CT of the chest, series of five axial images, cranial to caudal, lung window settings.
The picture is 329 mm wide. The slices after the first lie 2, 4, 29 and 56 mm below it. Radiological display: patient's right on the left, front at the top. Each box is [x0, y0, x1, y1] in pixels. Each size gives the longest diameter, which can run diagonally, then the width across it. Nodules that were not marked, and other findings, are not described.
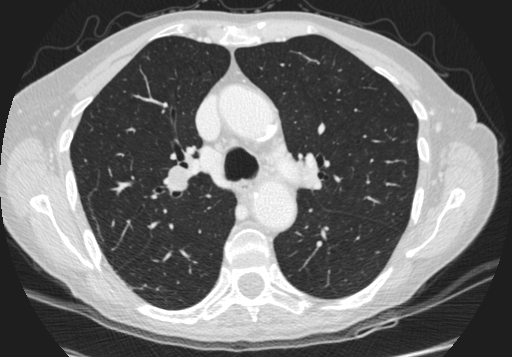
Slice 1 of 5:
This slice shows a solid lung nodule of about 16 by 13 mm in the right upper lung. It is of uniform soft-tissue density and hides the vessels within it. Position: [169, 167, 187, 190].
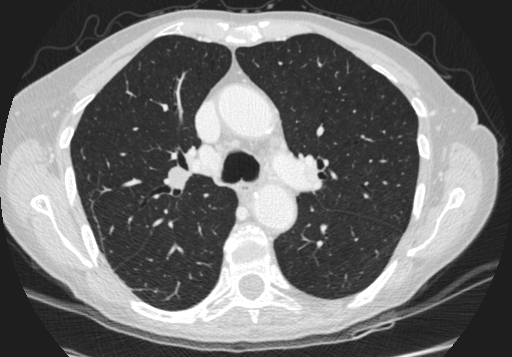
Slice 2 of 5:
Solid lung nodule in the right upper zone, about 14 by 13 mm. Its bounding box is [169, 167, 187, 188].
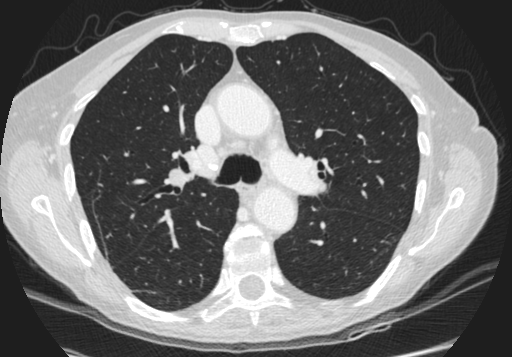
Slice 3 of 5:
There is a solid lung nodule in the right upper zone, measuring about 12 by 10 mm. It lies within [171, 171, 186, 188].
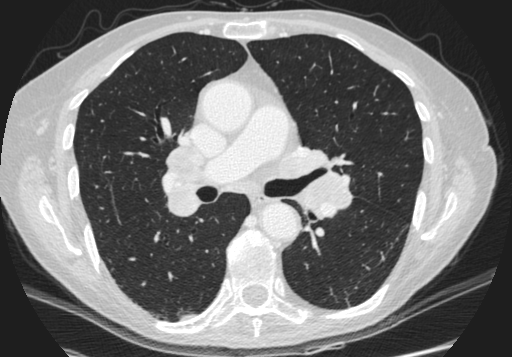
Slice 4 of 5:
No nodule is recorded at this level.
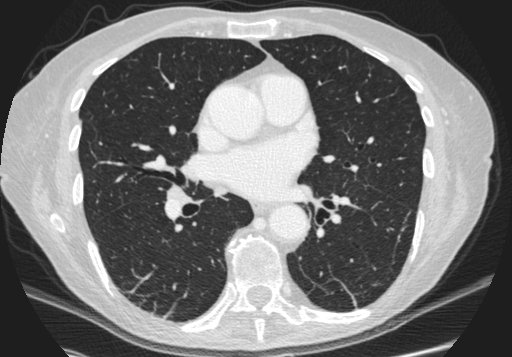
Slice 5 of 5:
No nodule is recorded at this level.
Impression: Solid lung nodule in the upper zone of the right lung, up to 16 mm on these images.